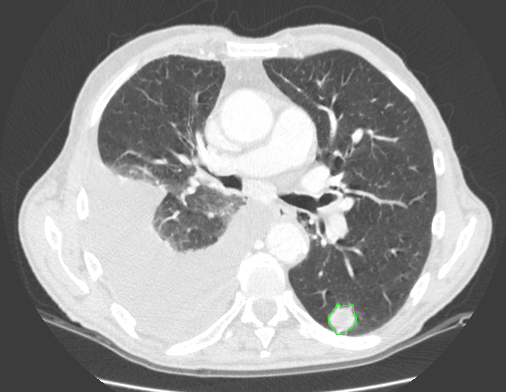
Chest CT, axial image, lung window settings.
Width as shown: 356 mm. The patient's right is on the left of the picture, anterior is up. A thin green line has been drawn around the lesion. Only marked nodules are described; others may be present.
{"findings": "A solid mass is seen in the left lung, posteriorly; it measures about 2.2 x 1.8 cm on this slice."}